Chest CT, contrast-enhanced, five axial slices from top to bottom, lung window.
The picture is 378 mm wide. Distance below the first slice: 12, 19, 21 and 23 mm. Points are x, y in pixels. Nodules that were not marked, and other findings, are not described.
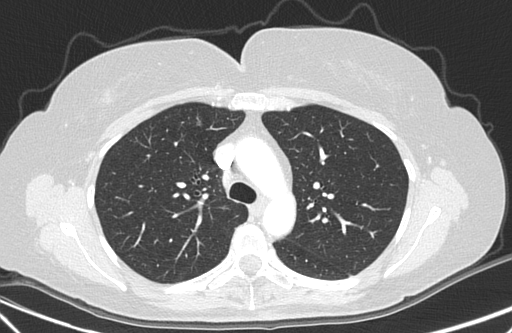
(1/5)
No nodule is marked on this slice.
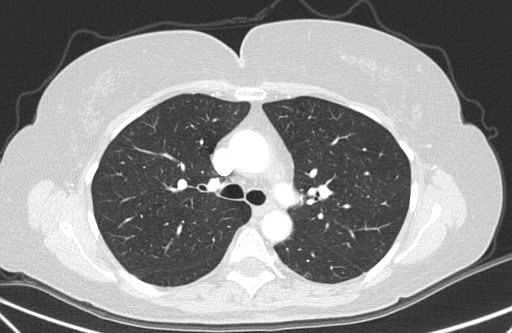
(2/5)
No marked nodule on this slice.
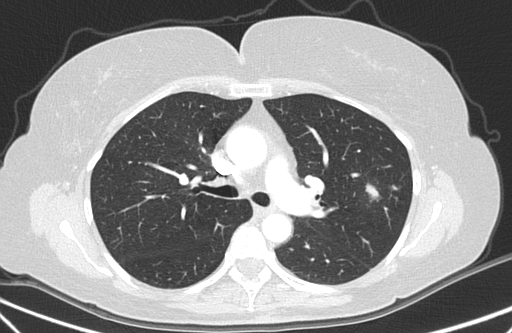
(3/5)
A solid nodule is seen in the left mid zone; it measures about 1.4 x 0.8 cm on this slice. It lies at (370, 189).
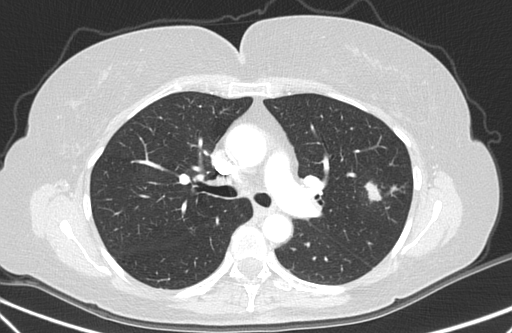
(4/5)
There is a solid nodule in the left mid lung, surrounded by aerated lung, measuring about 1.7 x 1.2 cm. Position: (374, 194).
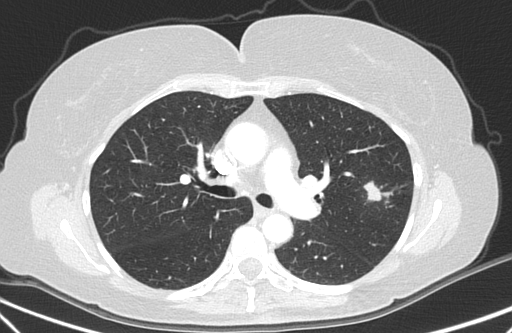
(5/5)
There is a solid nodule in the mid zone of the left lung, surrounded by aerated lung, measuring about 1.6 x 1.2 cm. Location on the image: (374, 194).
IMPRESSION: Solid nodule in the left mid lung, up to 1.7 cm on these images.